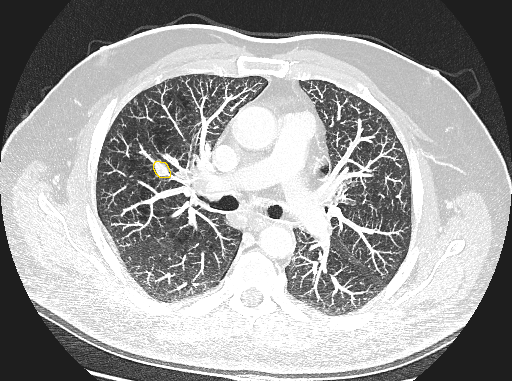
Thoracic CT, 9 mm axial MIP, lung window.
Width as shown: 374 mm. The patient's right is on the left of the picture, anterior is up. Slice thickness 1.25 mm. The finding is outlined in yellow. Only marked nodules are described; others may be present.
{"findings": "This projection shows an oval solid lung nodule of about 1.4 x 0.9 cm in the mid zone of the right lung.", "impression": "1.4 cm solid lung nodule in the right mid zone."}